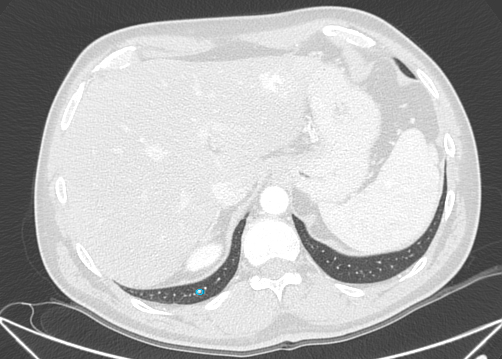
Thoracic CT, contrast-enhanced, transverse slice, lung window.
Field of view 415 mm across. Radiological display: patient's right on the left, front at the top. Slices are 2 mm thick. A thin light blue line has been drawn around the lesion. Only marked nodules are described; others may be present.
Findings: A nodule is seen in the right basal lung, posterior, peripheral; it measures about 0.4 x 0.4 cm on this slice. It lies about 6 mm from the chest wall pleura.
IMPRESSION: Nodule in the right basal lung, 0.4 cm in average diameter.